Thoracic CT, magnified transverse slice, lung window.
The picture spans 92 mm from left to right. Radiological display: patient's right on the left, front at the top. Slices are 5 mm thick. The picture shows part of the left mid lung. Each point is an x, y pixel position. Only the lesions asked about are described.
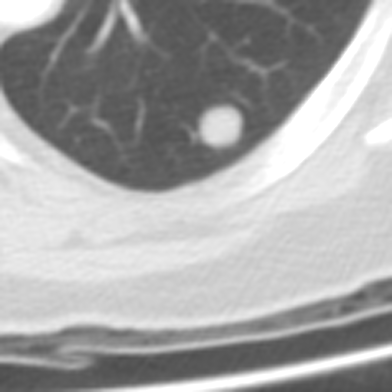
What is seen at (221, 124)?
Round solid pulmonary nodule in the left mid zone, peripheral, about 1.2 x 1.1 cm.